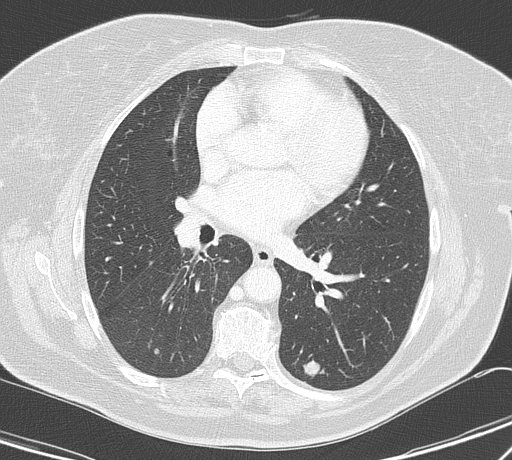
Chest CT, transverse slice, lung window (level -600, width 1600 HU).
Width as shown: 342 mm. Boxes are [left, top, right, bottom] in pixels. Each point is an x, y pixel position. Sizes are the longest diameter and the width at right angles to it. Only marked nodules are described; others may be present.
On this image: Three nodules are seen on this slice. (1) 4 by 2 mm lung nodule in the right mid lung, at (151, 263). (2) 6 by 4 mm lung nodule in the right mid lung, posterior, at (157, 351). (3) Solid lung nodule, 16 by 11 mm, in the left lung, posterior, close to the pleura, within [303, 360, 325, 377].
Conclusion: Three pulmonary nodules in both lungs, the largest 16 mm on this slice.